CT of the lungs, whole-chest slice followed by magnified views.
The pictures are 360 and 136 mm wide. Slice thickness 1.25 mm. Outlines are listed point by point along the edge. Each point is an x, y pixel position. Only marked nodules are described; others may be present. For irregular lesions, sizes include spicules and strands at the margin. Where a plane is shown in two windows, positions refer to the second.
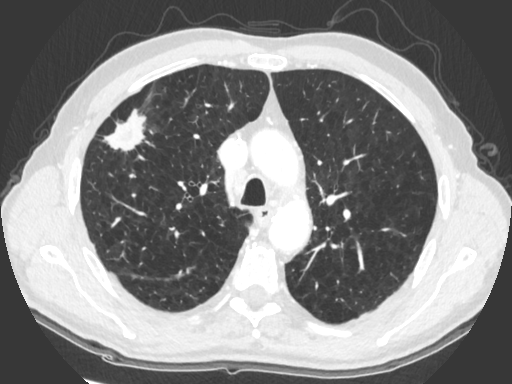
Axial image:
A group of merging nodules or irregular mass is seen in the right upper lung, anterior, peripheral; it measures about 32 x 23 mm on this slice. Its edge follows 144,117 138,117 134,110 128,121 122,125 117,124 115,132 105,139 115,148 133,147 143,137 141,123.
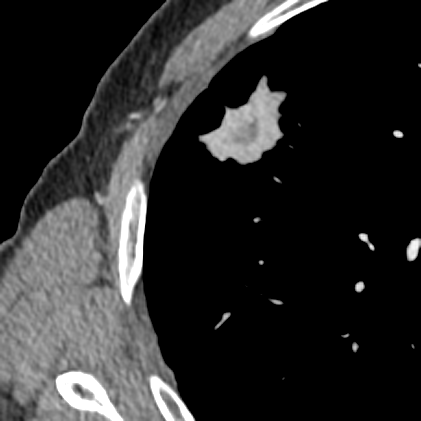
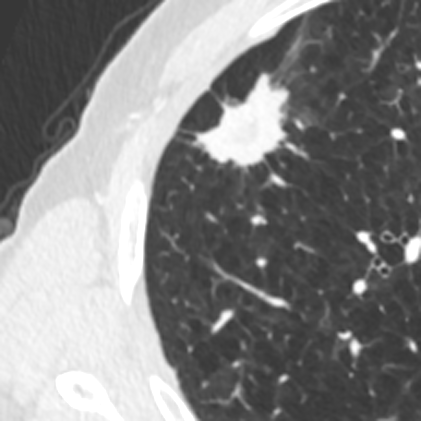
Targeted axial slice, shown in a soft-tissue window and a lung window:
There is an irregular mass or group of merging nodules in the right upper zone, close to the pleura, measuring about 32 x 23 mm. On the soft-tissue window it remains visible, about 110 HU. Its outline runs through 285,93 270,91 262,77 248,102 225,107 220,125 199,140 221,160 250,163 282,136 278,106.
Conclusion: Solid mass in the right upper lung, up to 32 mm on these images.